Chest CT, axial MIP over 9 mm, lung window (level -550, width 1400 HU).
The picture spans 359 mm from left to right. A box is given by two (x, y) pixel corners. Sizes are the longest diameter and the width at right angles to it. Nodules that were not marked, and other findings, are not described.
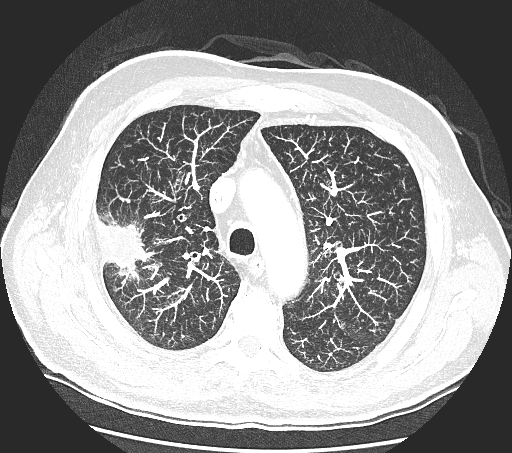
Findings: A solid lung mass is seen in the right upper lobe; it measures about 46 x 33 mm on this projection. It lies within (95, 216)-(148, 275).
Impression: Right upper lobe: solid lung mass, 46 mm.